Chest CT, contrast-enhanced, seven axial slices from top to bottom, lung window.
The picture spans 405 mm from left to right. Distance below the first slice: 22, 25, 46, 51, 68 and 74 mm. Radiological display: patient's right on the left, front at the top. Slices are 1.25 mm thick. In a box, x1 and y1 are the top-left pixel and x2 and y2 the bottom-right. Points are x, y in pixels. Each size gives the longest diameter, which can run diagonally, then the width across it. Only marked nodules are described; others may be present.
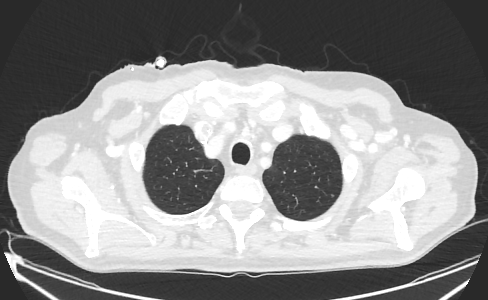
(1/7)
There is a nodule in the apical zone of the left lung, subpleural, measuring about 4 mm. Distance to the pleura is about 3 mm. It lies at (332, 195).
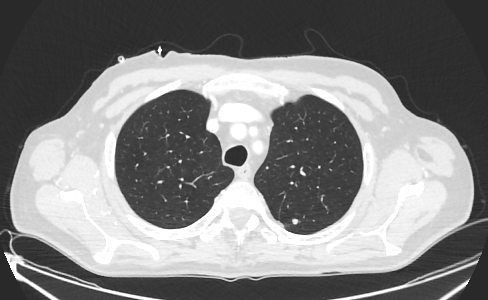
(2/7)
Two nodules are seen on this slice. (1) Nodule, 3 mm, in the left upper lung, at (267, 167). (2) Nodule, 6 mm, in the left upper zone, posteriorly, peripheral, within x1=293 y1=219 x2=299 y2=225.
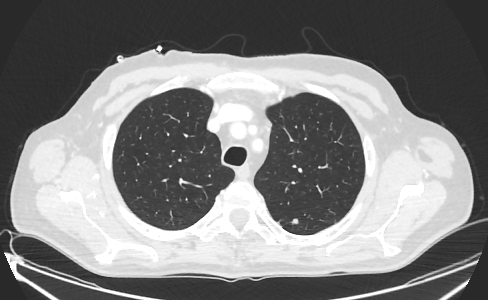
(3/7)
A nodule is seen in the upper zone of the left lung, posteriorly, peripheral; it measures about 6 mm on this slice. Location on the image: x1=293 y1=219 x2=299 y2=224.
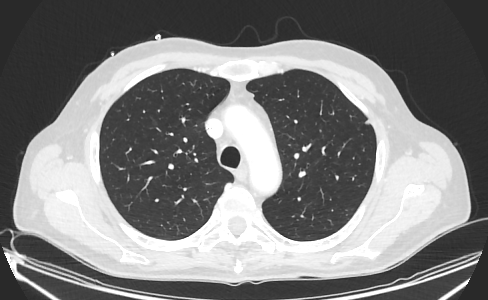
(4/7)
A solid nodule is seen in the left upper zone; it measures about 4 mm on this slice. This slice passes near its upper edge. Position: (367, 123).
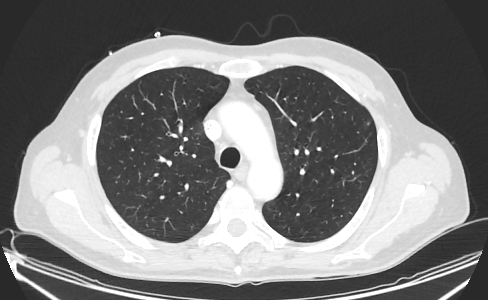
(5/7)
A solid nodule is seen in the left upper lung; it measures about 4 mm on this slice. It is larger on the slices above. Location on the image: (369, 124).
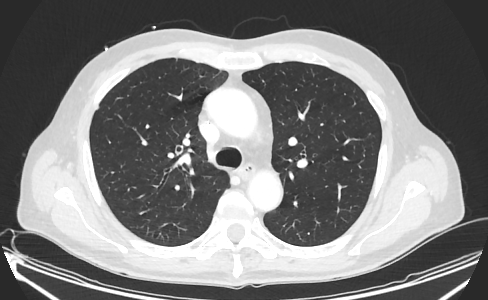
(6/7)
A nodule is seen in the upper zone of the right lung, anteriorly; it measures about 5 by 3 mm on this slice. It is larger on the slices below. Location on the image: (98, 108).
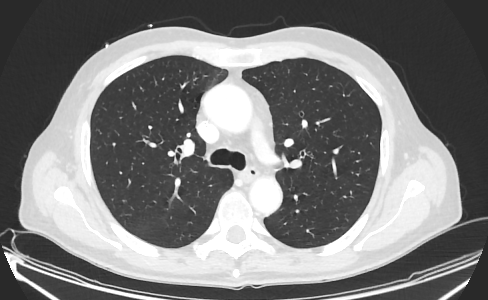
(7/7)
There is a nodule in the right lung, surrounded by aerated lung, measuring about 3 mm. Position: (135, 158).
Conclusion: Multiple pulmonary nodules in both lungs.